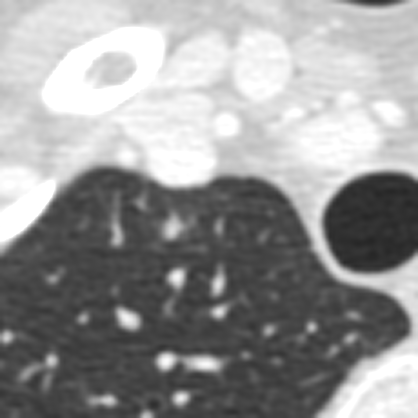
Thoracic CT, magnified axial slice, lung window (level -500, width 1500 HU).
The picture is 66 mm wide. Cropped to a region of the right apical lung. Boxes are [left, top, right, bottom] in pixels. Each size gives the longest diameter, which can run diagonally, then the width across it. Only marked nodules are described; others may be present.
This slice shows a nodule of about 4 x 2 mm in the apical zone of the right lung, close to the pleura. Position: [167, 218, 184, 238].